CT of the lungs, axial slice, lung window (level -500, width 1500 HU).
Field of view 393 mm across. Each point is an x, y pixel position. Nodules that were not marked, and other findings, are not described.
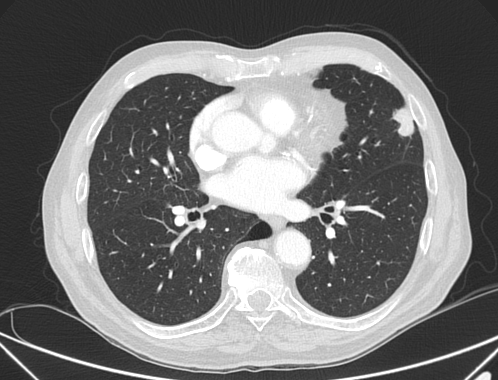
There is an irregular solid nodule in the left mid lung, anteriorly, abutting the pleura, measuring about 2.2 x 1.6 cm. It is of uniform soft-tissue density and hides the vessels within it. It lies at (404, 116).